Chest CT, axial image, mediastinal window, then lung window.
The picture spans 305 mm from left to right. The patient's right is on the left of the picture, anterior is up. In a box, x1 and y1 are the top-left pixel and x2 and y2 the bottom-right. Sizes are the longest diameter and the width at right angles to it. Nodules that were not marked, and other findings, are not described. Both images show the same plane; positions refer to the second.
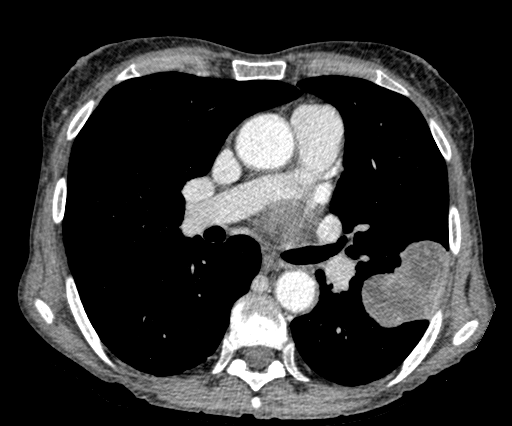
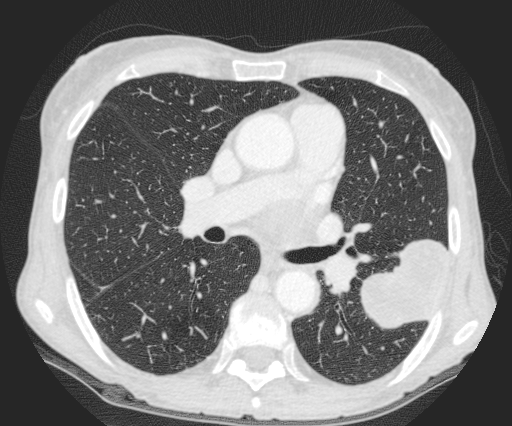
{"findings": "A solid mass is seen in the mid zone of the left lung, abutting the pleura; it measures about 63 by 44 mm on this slice.", "appearance": "It is of uniform soft-tissue density and hides the vessels within it. On the soft-tissue window it remains visible, about 40 HU.", "position": "It lies within x1=361 y1=240 x2=449 y2=328.", "impression": "63 mm solid mass in the left mid lung."}